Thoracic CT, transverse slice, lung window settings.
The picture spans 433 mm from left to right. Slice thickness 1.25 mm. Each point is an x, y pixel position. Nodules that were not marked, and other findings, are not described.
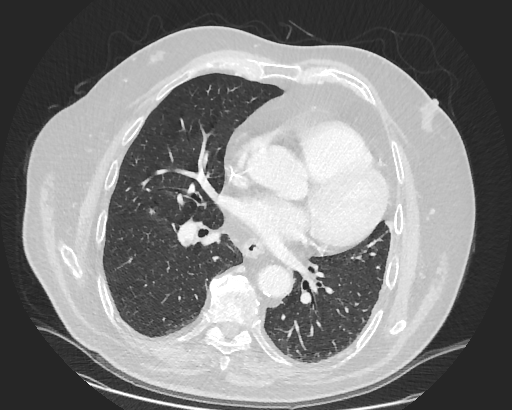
On this image: A solid nodule is seen in the right lung, away from the chest wall; it measures about 5 mm on this slice. It lies at (152, 211).